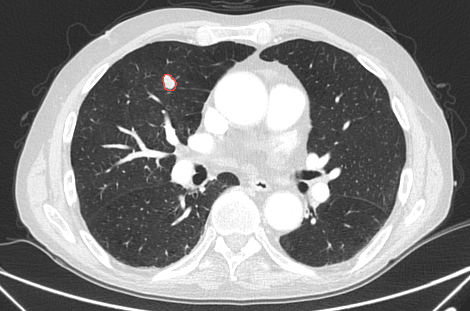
CT of the lungs, contrast-enhanced, axial slice through the mid lungs, lung window settings.
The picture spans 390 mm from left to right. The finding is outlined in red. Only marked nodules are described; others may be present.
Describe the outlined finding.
There is an ovoid lung nodule in the right mid zone, anterior, surrounded by aerated lung, measuring about 13 x 9 mm.